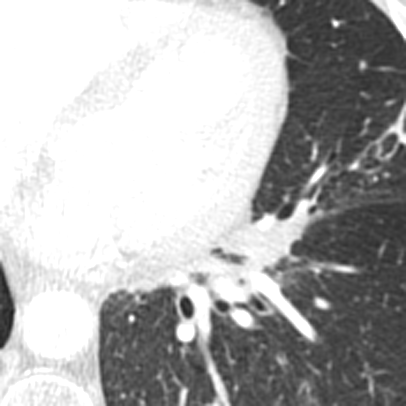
CT of the lungs, six magnified axial slices from top to bottom, lung window (level -550, width 1400 HU).
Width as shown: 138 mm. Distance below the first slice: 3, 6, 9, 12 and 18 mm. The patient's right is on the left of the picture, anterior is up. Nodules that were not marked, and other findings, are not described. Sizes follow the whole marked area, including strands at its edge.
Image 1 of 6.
Solid mass in the lung, about 31 by 16 mm.
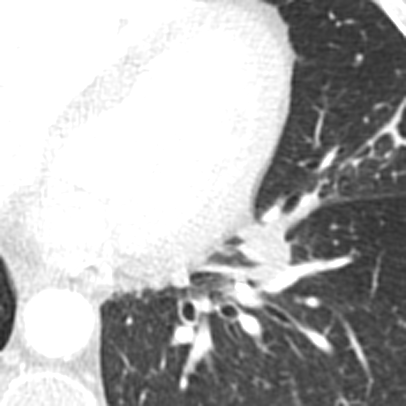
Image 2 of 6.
This slice shows a solid mass of about 23 by 20 mm in the lung.
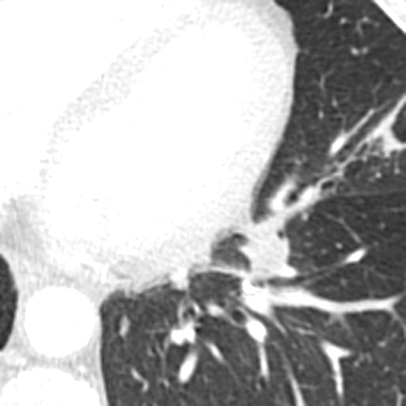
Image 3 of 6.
There is a solid mass in the lung, measuring about 26 by 21 mm. It is dense throughout, with no ground-glass part.
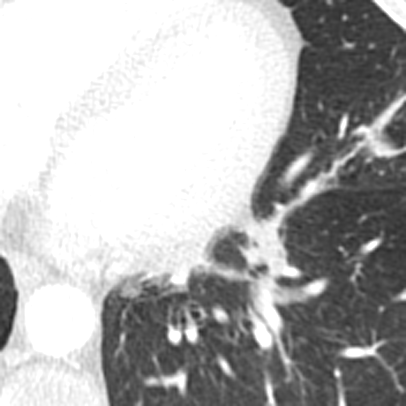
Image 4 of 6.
A solid mass is seen in the lung; it measures about 34 by 26 mm on this slice.
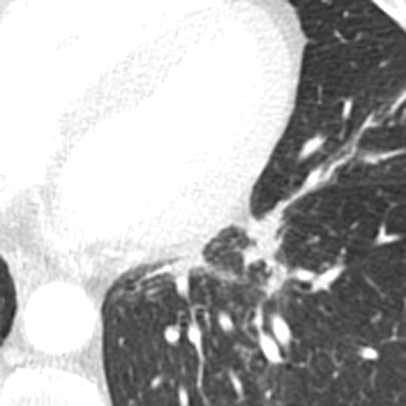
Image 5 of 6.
A solid mass is seen in the lung; it measures about 25 by 17 mm on this slice. It is larger on the slices above.
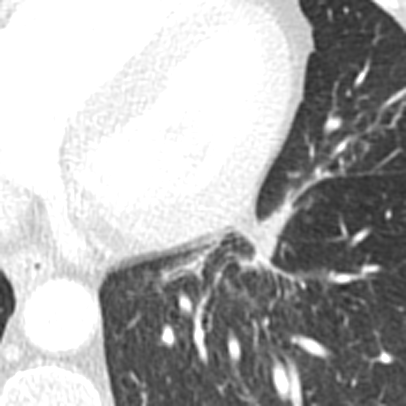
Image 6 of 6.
Solid mass in the lung, about 24 by 9 mm. It is larger on the slices above.
Summary: Solid mass in the lung, up to 34 mm on these images.